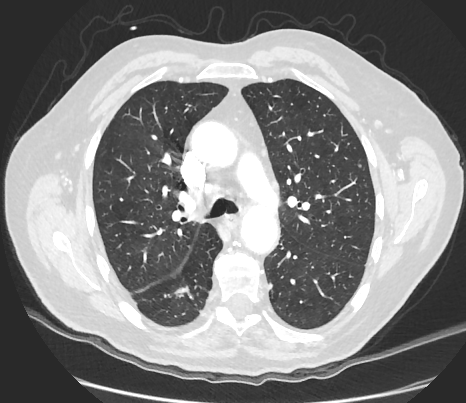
CT of the chest, contrast-enhanced, series of five axial images, cranial to caudal, lung window settings.
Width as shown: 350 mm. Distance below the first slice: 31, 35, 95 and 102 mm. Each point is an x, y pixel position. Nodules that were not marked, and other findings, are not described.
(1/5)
There are two pulmonary nodules on this slice. (1) 11 x 6 mm solid lesion in the right lung, posterior, away from the chest wall, at (183, 289). (2) Lung nodule, 6 x 4 mm, in the left lung, posterior, at (271, 285).
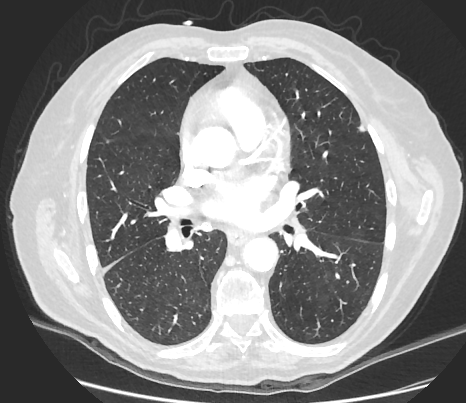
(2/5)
There is a solid lung nodule in the left mid zone, anteriorly, in contact with the chest wall pleura, measuring about 6 mm. Position: (362, 129).
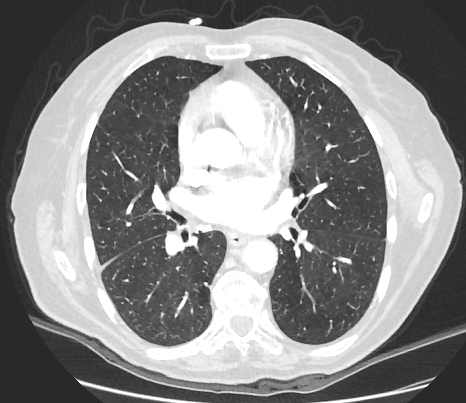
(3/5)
This slice shows a lung nodule of about 4 mm in the right mid zone, posterior, abutting the mediastinal or hilar structures. It lies at (206, 284).
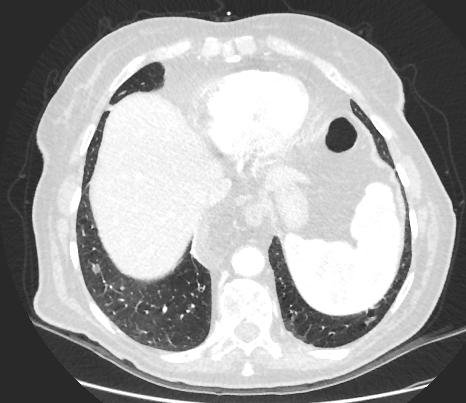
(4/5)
There is a solid lung nodule in the right lower lobe, measuring about 7 mm. It lies at (96, 268).
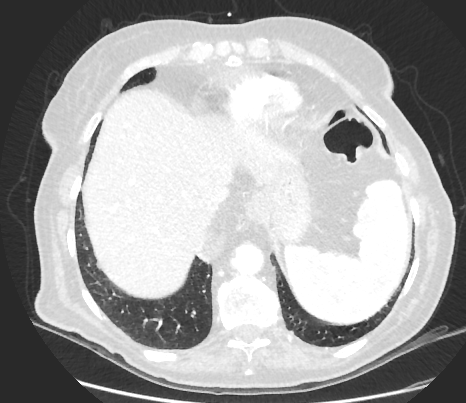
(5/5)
This slice shows a solid lung nodule of about 8 x 3 mm in the right lower lobe. It is larger on the slices above. It lies at (98, 265).
Impression: Multiple pulmonary nodules in both lungs.